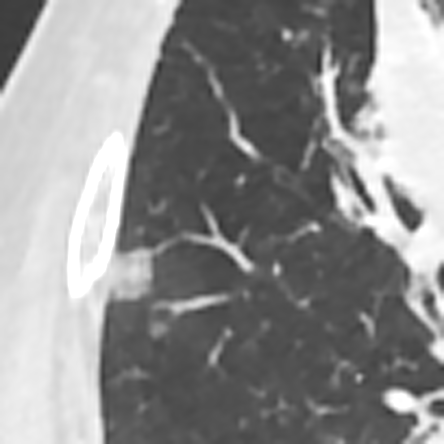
Chest CT, axial image, magnified, lung window (level -600, width 1500 HU).
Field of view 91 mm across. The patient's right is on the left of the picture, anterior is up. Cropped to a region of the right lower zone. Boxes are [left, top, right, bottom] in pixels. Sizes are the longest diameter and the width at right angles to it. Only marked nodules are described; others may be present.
Subsolid nodule in the lower zone of the right lung, about 1.2 x 1.0 cm. It lies within [109, 252, 156, 308].